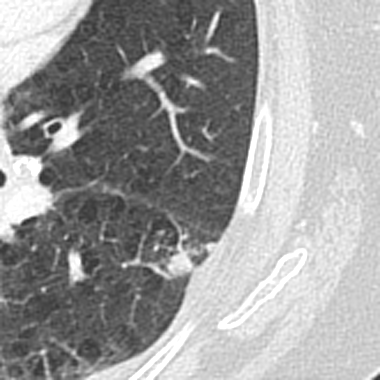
Thoracic CT, series of five enlarged axial images, cranial to caudal, lung window (level -600, width 1600 HU).
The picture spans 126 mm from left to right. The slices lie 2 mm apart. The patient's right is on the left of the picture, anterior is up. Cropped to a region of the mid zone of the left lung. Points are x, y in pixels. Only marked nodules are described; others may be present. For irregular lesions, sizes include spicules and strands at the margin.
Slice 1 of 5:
Solid nodule in the mid zone of the left lung, about 9 mm. Position: (180, 265).
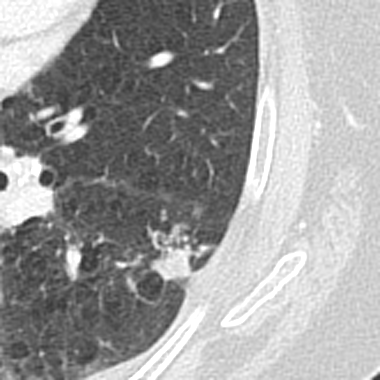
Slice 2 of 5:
It measures about 15 x 12 mm on this slice.
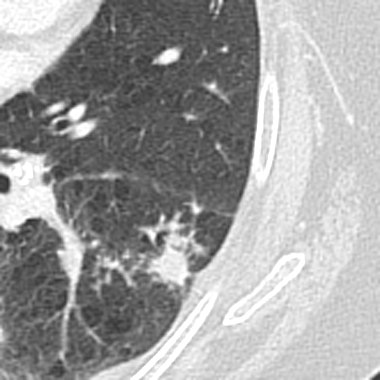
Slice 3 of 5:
It measures about 21 x 18 mm on this slice.
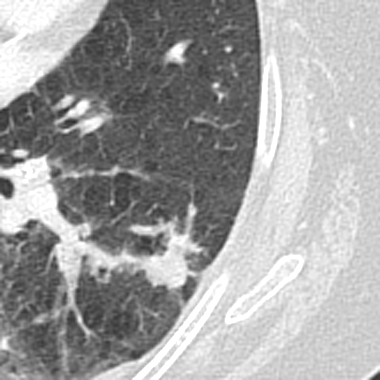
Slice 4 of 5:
It measures about 26 x 21 mm on this slice. It is dense throughout, with no ground-glass part.
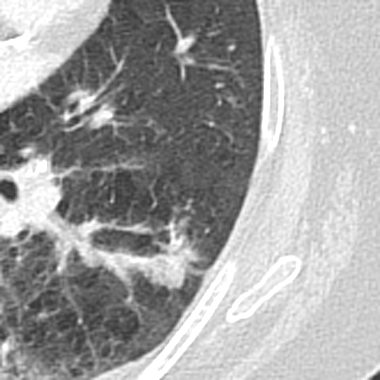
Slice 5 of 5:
The nodule measures about 24 x 20 mm here.
Conclusion: Solid nodule in the left mid lung, up to 26 mm on these images.